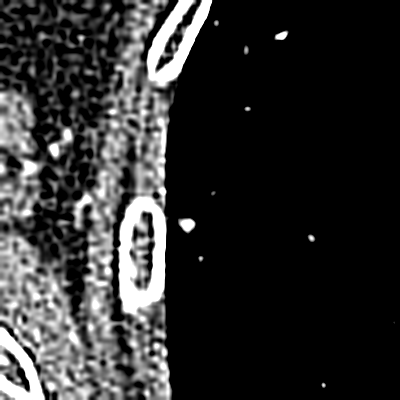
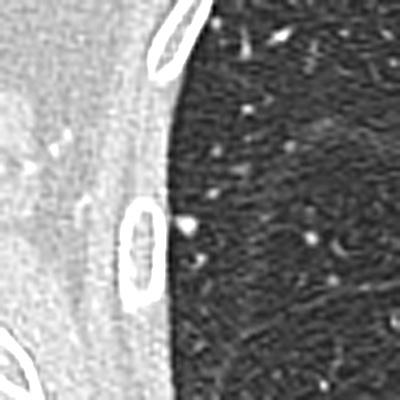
Thoracic CT, transverse slice, magnified, shown in a soft-tissue window and a lung window.
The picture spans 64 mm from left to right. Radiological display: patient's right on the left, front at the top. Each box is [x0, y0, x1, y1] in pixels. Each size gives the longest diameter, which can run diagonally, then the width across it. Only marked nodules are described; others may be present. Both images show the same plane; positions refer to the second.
There is a pulmonary nodule in the lung, in contact with the chest wall pleura, measuring about 0.4 x 0.4 cm. Location on the image: [176, 215, 201, 236].